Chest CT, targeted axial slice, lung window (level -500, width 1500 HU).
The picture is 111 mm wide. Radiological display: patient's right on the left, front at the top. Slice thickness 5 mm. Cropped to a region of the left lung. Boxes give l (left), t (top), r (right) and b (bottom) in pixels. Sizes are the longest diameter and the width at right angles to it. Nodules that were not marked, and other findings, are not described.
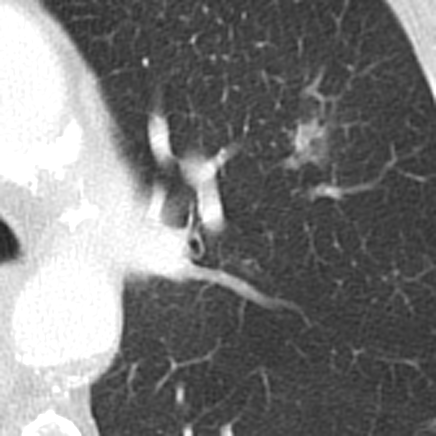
On this image: A solid pulmonary nodule is seen in the left lung; it measures about 10 by 9 mm on this slice. Its bounding box is l=296, t=122, r=326, b=160.